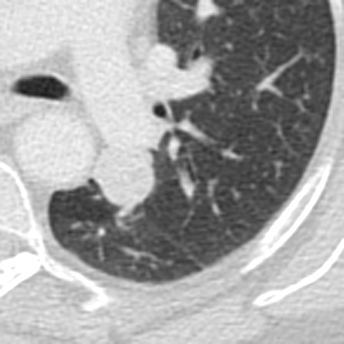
CT of the chest, magnified axial image, lung window settings.
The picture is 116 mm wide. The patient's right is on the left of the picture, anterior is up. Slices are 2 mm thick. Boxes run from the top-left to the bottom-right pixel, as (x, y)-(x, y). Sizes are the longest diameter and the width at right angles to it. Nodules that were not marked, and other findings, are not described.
Solid nodule in the lung, about 23 by 21 mm. It lies within (93, 148)-(156, 213).